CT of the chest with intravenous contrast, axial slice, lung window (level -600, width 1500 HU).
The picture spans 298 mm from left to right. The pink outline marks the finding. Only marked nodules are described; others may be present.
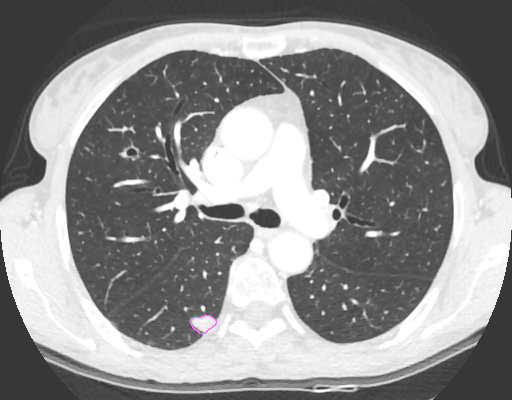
- Findings: This slice shows a solid nodule of about 14 by 10 mm in the right lung, posteriorly.
- Appearance: It is dense throughout, with no ground-glass part.